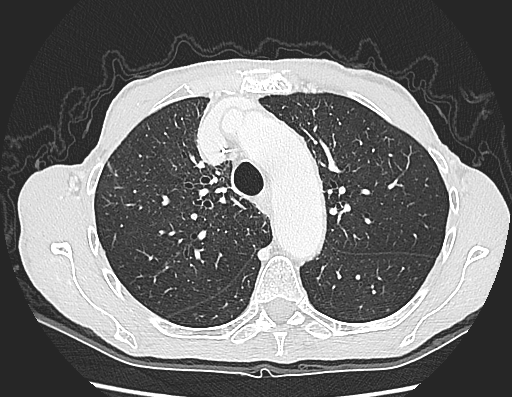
CT of the chest with intravenous contrast, four axial slices from top to bottom, lung window (level -500, width 1500 HU).
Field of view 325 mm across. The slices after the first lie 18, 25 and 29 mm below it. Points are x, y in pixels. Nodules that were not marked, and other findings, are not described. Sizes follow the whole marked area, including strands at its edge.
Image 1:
No nodule is recorded at this level.
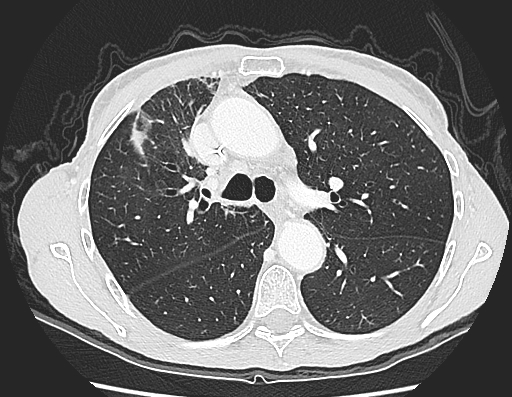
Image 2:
Solid mass in the right lung, anteriorly, about 30 x 15 mm. This slice passes near its upper edge. Position: (142, 124).
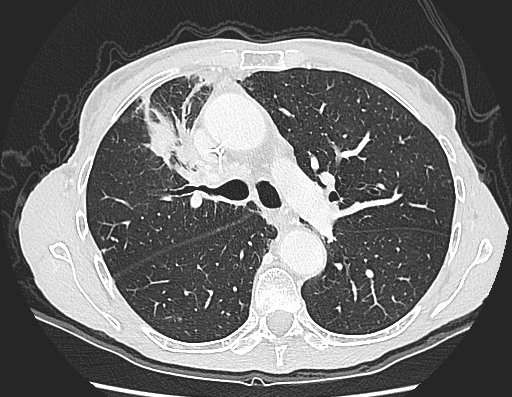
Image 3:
About 67 x 29 mm here. Position: (173, 143).
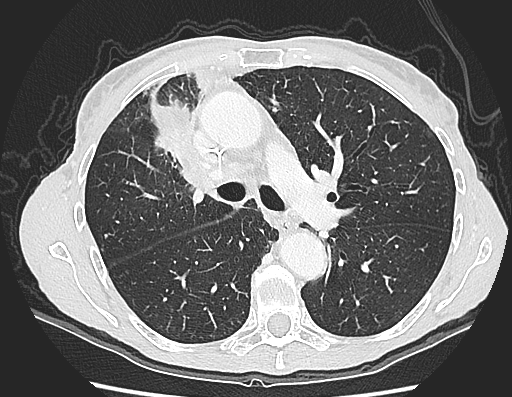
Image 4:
It measures about 76 x 32 mm in its largest part on this slice. It is cut in two separate parts on this slice. It is largest on this slice. It is dense throughout, with no ground-glass part. Position: (175, 124).
Impression: Solid mass in the right lung, up to 76 mm on these images.